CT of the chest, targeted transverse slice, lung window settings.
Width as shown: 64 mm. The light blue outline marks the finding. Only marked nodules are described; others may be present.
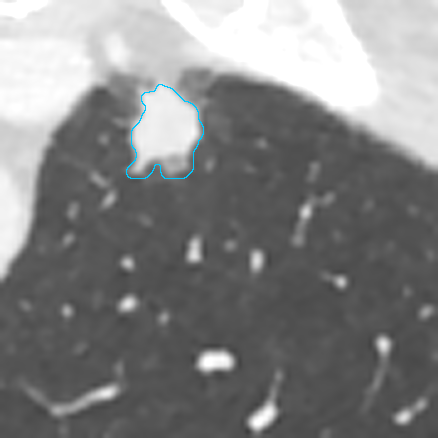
Description: A solid nodule is seen in the lung, abutting the pleura; it measures about 14 x 11 mm on this slice. It is of uniform soft-tissue density and hides the vessels within it.
Impression: Solid nodule in the lung, 14 mm.